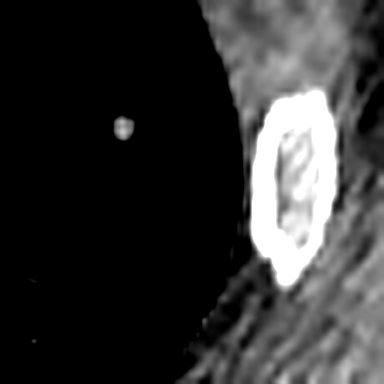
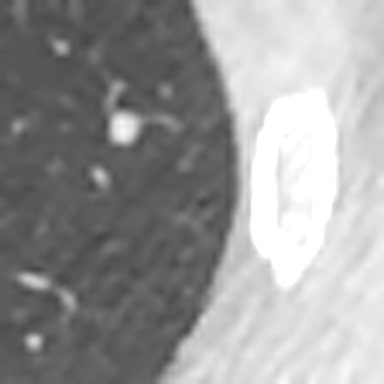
CT of the lungs, multiplanar views of a nodule.
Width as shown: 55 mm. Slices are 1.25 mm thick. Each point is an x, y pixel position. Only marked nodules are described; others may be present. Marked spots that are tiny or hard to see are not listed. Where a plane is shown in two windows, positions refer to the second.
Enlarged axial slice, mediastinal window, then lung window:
A nodule is seen in the lung; it measures about 6 mm on this slice. Location on the image: (127, 132).
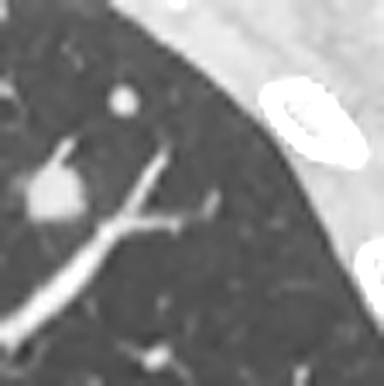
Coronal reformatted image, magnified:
This plane shows a nodule of about 5 mm in the lung. It lies at (123, 100).
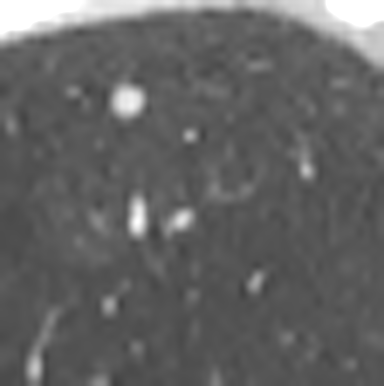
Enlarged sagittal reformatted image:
A nodule is seen in the lung; it measures about 5 mm on this plane. Location on the image: (127, 100).
Conclusion: Nodule in the lung. It is 6 mm at its widest and spans 4 mm craniocaudally.